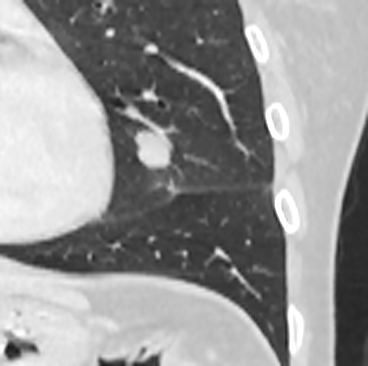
Chest CT, targeted coronal reformatted image, lung window.
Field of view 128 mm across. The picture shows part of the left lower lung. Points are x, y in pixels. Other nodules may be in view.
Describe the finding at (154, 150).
Solid nodule in the left lower lung, about 15 by 10 mm.